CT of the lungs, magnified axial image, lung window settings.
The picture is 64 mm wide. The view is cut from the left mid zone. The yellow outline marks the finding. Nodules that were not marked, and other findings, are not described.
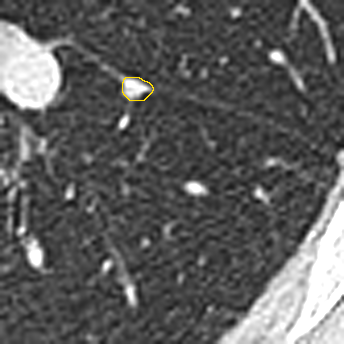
Findings: Solid pulmonary nodule in the left mid lung, about 0.5 x 0.4 cm.